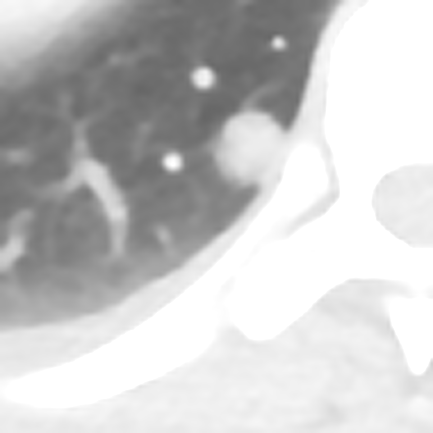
CT of the lungs, enlarged axial slice, lung window.
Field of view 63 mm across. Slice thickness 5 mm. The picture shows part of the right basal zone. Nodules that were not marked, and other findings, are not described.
- Findings: This slice shows a round solid nodule of about 11 by 10 mm in the right basal lung.
- Appearance: It is dense throughout, with no ground-glass part.
- Impression: Solid nodule in the basal zone of the right lung, 11 mm.